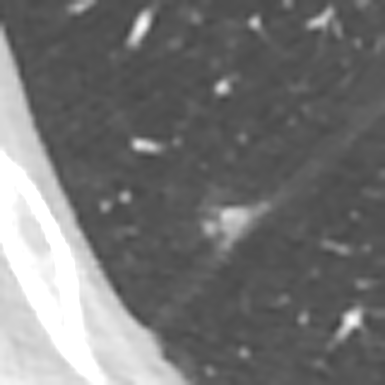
CT of the lungs, targeted transverse slice, lung window.
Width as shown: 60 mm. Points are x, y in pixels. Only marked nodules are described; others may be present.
- Findings: This slice shows a subsolid nodule of about 9 by 5 mm in the lung.
- Position: (225, 229).